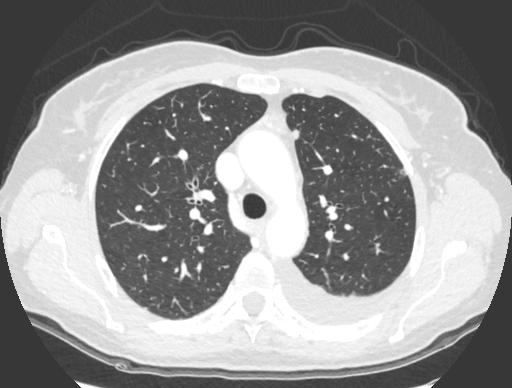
CT of the chest with intravenous contrast, transverse slice, lung window.
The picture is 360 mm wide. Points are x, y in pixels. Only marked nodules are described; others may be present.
Findings: This slice shows a nodule of about 7 x 5 mm in the left lung, anteriorly. Location on the image: (296, 133).
Conclusion: Nodule in the left lung, 6 mm in average diameter.